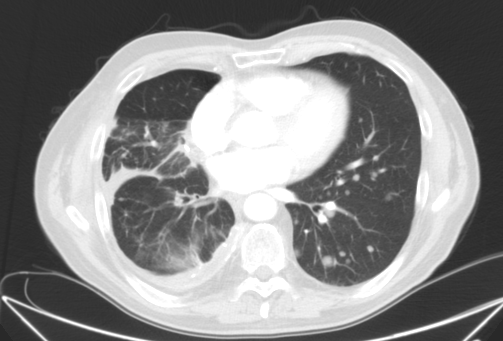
Thoracic CT with intravenous contrast, axial slice, lung window settings.
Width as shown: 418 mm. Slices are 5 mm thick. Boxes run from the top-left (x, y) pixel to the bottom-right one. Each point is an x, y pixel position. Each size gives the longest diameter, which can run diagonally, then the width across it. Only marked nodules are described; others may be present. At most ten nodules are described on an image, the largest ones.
This slice shows many nodules. (1) 6 x 4 mm nodule in the mid zone of the left lung, at (296, 222). (2) 8 x 6 mm nodule in the left mid lung, posteriorly, within (294, 248) to (301, 257). (3) Solid nodule, 12 x 10 mm, in the left lung, posteriorly, within (322, 256) to (334, 267). (4) 7 mm nodule in the mid zone of the left lung, posterior, surrounded by aerated lung, within (338, 250) to (346, 256). (5) Nodule, 5 mm, in the left mid zone, away from the chest wall, at (347, 193). (6) 5 mm nodule in the left lung, posterior, at (348, 261). (7) 7 mm nodule in the left mid zone, surrounded by aerated lung, within (352, 174) to (359, 181). (8) 6 mm nodule in the left mid lung, posteriorly, surrounded by aerated lung, at (370, 250). (9) 5 mm nodule in the mid zone of the left lung, surrounded by aerated lung, at (374, 174). (10) 7 x 5 mm nodule in the left lung, within (385, 195) to (392, 200).